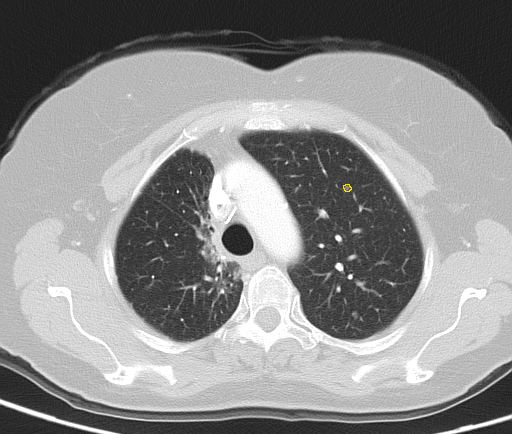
CT of the chest, contrast-enhanced, axial slice, lung window settings.
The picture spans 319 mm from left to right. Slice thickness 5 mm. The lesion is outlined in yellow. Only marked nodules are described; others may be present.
FINDINGS: A nodule is seen in the left upper lung, anteriorly, away from the chest wall; it measures about 4 mm on this slice.
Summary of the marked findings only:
4 mm nodule in the left upper zone.